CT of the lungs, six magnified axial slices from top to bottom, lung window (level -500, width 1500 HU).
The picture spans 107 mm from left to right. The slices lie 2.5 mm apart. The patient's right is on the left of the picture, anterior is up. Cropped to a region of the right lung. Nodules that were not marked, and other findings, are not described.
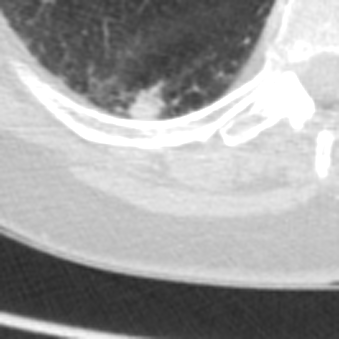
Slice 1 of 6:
This slice shows a lung nodule of about 16 by 10 mm in the right lung.
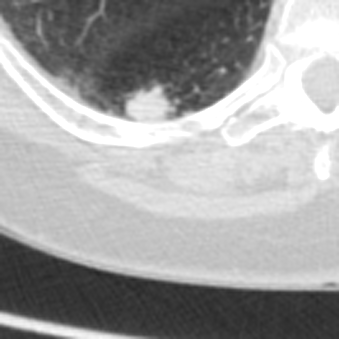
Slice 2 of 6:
About 16 by 14 mm here.
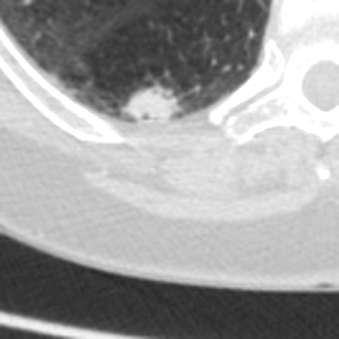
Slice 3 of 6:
The lung nodule measures about 20 by 11 mm here.
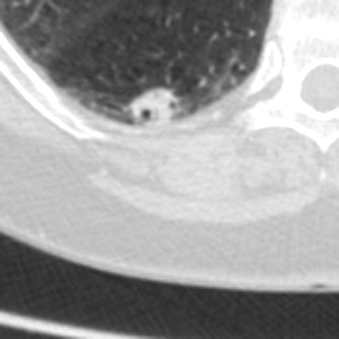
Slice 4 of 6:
About 17 by 11 mm here.
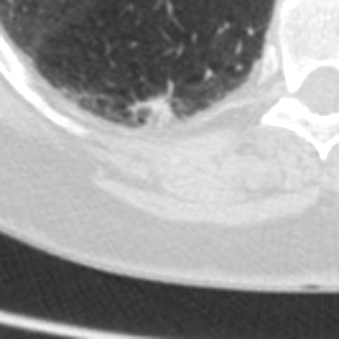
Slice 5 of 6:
At this level it is about 15 by 11 mm.
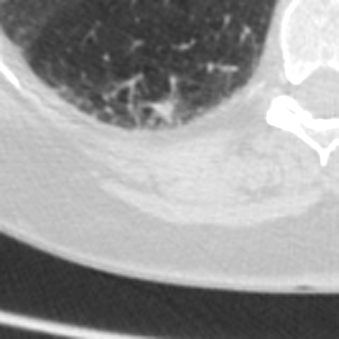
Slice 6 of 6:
The lung nodule measures about 10 by 9 mm here.
Impression: Lung nodule in the right lung, up to 20 mm on these images.